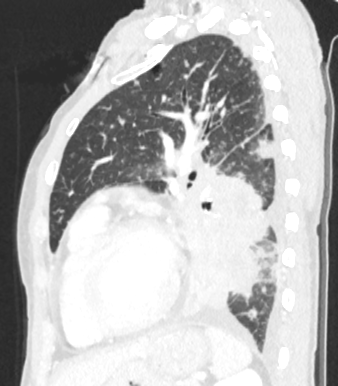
CT of the lungs, sagittal reformatted image, lung window settings.
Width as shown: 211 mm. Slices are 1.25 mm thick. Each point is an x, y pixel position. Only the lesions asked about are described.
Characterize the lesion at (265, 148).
Lesion in the lung, posterior, about 14 x 12 mm.
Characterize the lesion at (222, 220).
Solid mass in the lung, posteriorly, about 84 x 78 mm.